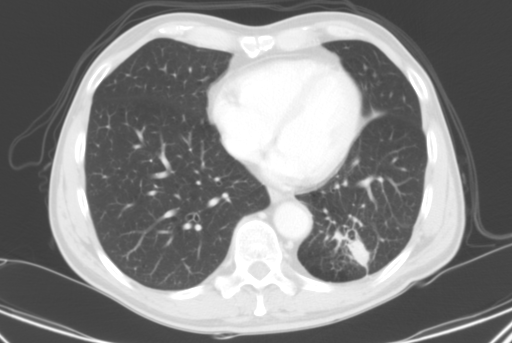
CT of the chest with intravenous contrast, axial image, lung window.
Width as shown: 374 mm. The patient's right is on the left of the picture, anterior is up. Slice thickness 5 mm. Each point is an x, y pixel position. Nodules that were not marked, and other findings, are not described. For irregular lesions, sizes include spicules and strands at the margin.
There is a solid lung mass in the left lung, posterior, measuring about 31 x 12 mm. It lies at (359, 252).